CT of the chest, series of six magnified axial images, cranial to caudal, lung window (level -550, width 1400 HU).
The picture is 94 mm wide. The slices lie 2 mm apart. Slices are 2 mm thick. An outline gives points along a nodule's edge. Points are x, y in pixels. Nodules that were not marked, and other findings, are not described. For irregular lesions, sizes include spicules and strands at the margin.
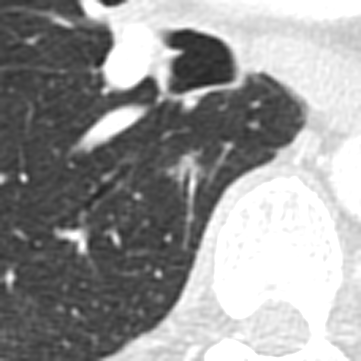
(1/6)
A nodule is seen in the lung; it measures about 10 by 8 mm on this slice. Its outline runs through 186,155 168,175 183,181 188,171 196,184 207,172 196,166 192,156.
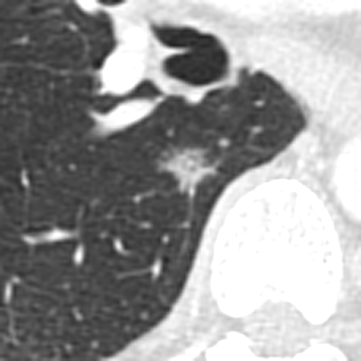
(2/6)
At this level it is about 12 by 12 mm. Its outline runs through 200,149 168,163 168,169 175,170 180,178 181,191 188,181 191,195 195,194 196,181 213,172 202,166.
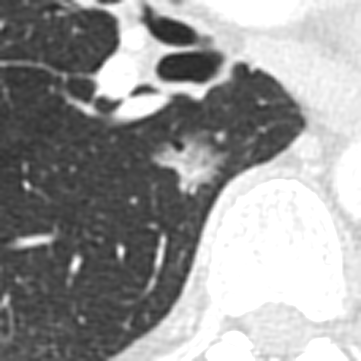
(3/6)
The nodule measures about 19 by 14 mm here. Its edge follows 227,157 210,158 212,149 191,140 184,152 166,146 155,162 175,167 184,177 181,194 191,186 194,195 214,179.
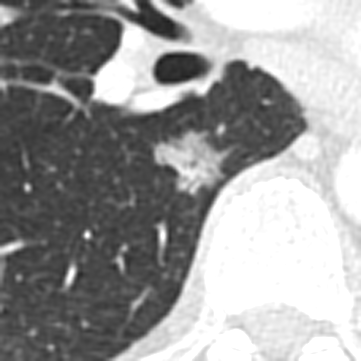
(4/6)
At this level it is about 19 by 16 mm. Its outline runs through 206,133 190,134 184,152 169,146 158,148 159,163 178,167 183,175 179,186 193,194 201,186 223,176 218,162 227,154 209,148 205,143.
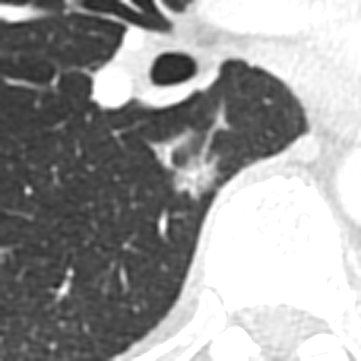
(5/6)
At this level it is about 14 by 10 mm. Its outline runs through 220,156 200,171 181,169 177,177 178,191 187,189 201,201 202,194 211,191 212,181 222,173 218,169.
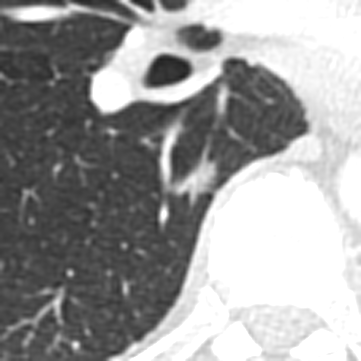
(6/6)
At this level it is about 11 by 6 mm. Its outline runs through 210,174 201,172 176,195 190,192 195,200 195,195 205,190.
Impression: Nodule in the lung, up to 19 mm on these images.